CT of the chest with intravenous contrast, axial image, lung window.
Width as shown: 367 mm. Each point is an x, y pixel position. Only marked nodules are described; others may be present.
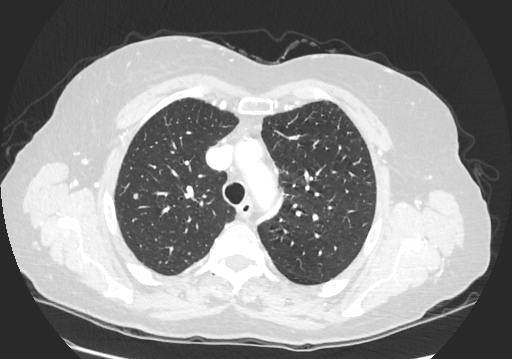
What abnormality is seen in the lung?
This slice shows a nodule of about 0.5 x 0.4 cm in the right upper lobe.
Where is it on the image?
Position: (136, 196).